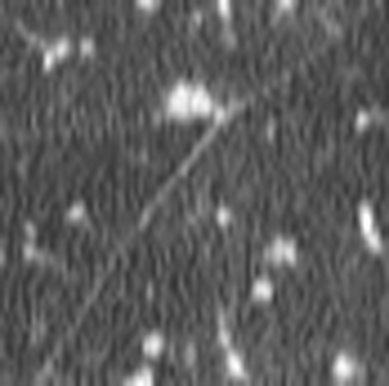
Thoracic CT, targeted sagittal reformatted image, lung window.
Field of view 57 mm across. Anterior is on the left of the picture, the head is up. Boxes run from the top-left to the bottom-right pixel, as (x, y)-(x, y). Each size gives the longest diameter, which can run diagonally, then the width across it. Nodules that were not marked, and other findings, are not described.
Findings: This plane shows a solid nodule of about 7 mm in the lung. Location on the image: (166, 81)-(213, 114).
Summary: Solid nodule in the lung, mean diameter 7 mm.